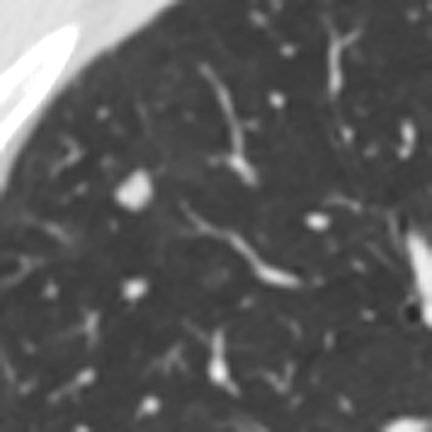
CT of the lungs, axial slice, magnified, lung window settings.
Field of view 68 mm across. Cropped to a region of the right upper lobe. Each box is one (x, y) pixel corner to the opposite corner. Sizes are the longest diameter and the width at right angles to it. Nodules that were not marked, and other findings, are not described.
This slice shows a nodule of about 0.4 x 0.3 cm in the right upper lobe. Location on the image: (122, 180) to (145, 201).